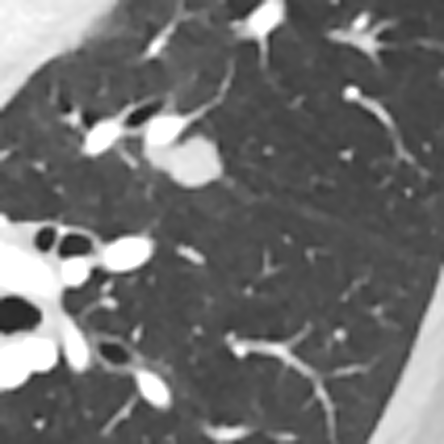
CT of the lungs, transverse slice, magnified, lung window settings.
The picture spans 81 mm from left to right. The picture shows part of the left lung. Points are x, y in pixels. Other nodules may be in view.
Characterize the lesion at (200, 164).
Solid nodule in the left lung, surrounded by aerated lung, about 1.5 x 1.0 cm. It is dense throughout, with no ground-glass part.